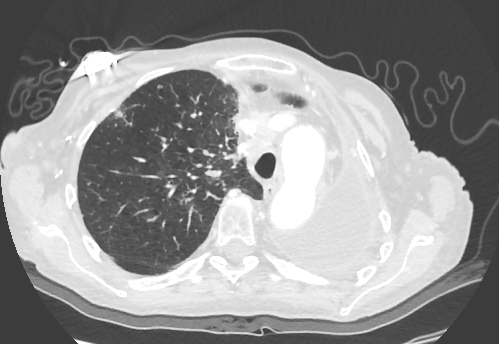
CT of the chest, axial slice, lung window settings.
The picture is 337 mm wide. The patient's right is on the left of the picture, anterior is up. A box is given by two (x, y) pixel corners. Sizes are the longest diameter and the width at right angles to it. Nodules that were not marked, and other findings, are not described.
Findings: This slice shows a lung nodule of about 5 mm in the right lung, anterior, against the costal pleura. Position: (116, 110)-(122, 117).
Conclusion: Right lung: lung nodule, 5 mm in average diameter.